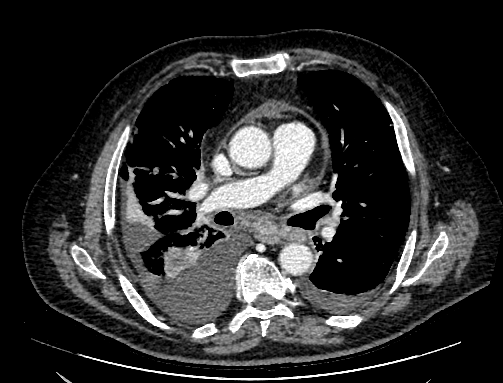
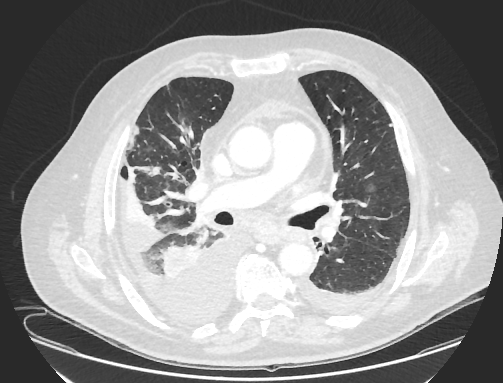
Chest CT, axial image, shown in a soft-tissue window and a lung window.
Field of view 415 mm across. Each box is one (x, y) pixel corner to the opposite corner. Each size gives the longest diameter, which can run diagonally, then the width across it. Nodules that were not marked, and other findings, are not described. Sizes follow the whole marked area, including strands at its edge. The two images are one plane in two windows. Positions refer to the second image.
Findings: This slice shows a solid mass of about 37 x 28 mm in the right lung, posterior. It is of soft-tissue attenuation, about 80 HU. Location on the image: (162, 245) to (203, 277).
IMPRESSION: Right lung: solid mass, 37 mm.